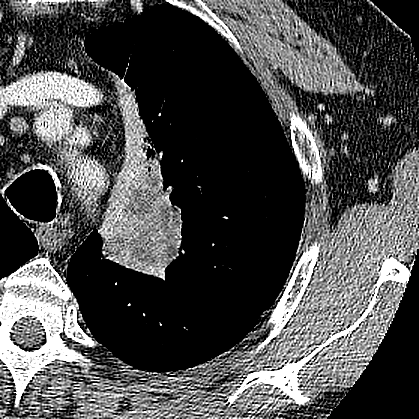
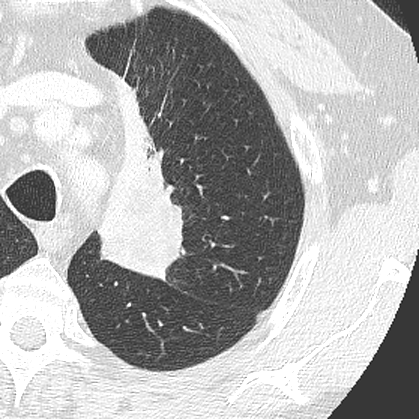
CT of the chest, magnified axial image, shown in a soft-tissue window and a lung window.
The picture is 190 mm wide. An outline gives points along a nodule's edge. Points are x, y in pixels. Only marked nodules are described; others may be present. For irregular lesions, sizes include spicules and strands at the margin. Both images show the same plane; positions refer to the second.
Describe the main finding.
A solid mass is seen in the lung, against the mediastinum or hilum; it measures about 94 x 39 mm on this slice.
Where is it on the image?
Its edge follows 115,75 126,167 102,221 102,258 161,278 178,264 184,249 179,210 170,200 172,189 161,185 163,152 154,156 133,91.